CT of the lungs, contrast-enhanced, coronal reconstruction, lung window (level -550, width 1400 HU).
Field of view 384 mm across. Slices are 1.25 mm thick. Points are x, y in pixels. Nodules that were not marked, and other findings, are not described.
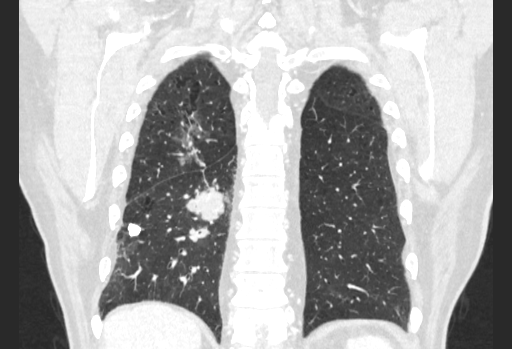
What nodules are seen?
Three nodules are seen on this plane. (1) Nodule, 12 by 11 mm, in the right lower zone, at (134, 230). (2) 15 by 11 mm solid nodule in the mid zone of the right lung, at (195, 234). (3) 30 by 26 mm solid nodule in the right mid zone, at (209, 205).